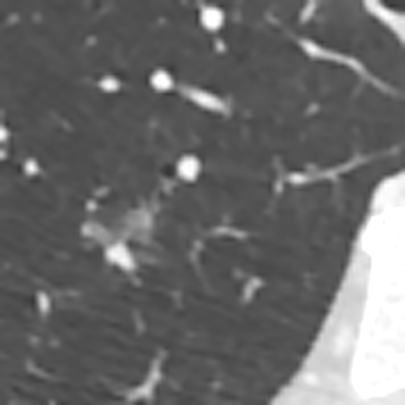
CT of the lungs, enlarged axial image, lung window (level -600, width 1600 HU).
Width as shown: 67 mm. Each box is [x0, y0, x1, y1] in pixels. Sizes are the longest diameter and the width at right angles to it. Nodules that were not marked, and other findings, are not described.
- Findings: An irregularly shaped part-solid nodule is seen in the lung, away from the chest wall; it measures about 1.2 x 0.6 cm on this slice.
- Appearance: A solid component lies within ground-glass opacity.
- Position: [87, 206, 158, 249].